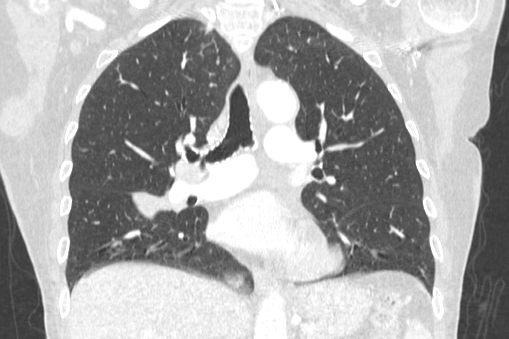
Chest CT, coronal reformat, lung window settings.
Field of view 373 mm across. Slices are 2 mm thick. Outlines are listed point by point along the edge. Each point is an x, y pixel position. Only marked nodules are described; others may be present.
Description: This plane shows two pulmonary lesions. (1) 39 by 18 mm solid mass in the right lung, outline 132,194 132,207 137,208 146,215 150,216 154,212 165,212 167,210 183,208 172,205 167,198 158,198 156,195 151,195 148,190 139,190. (2) Lung nodule, 5 by 3 mm, in the right upper lobe, at (218, 60).
Impression: Two pulmonary lesions in the right lung, the largest 39 mm on this plane.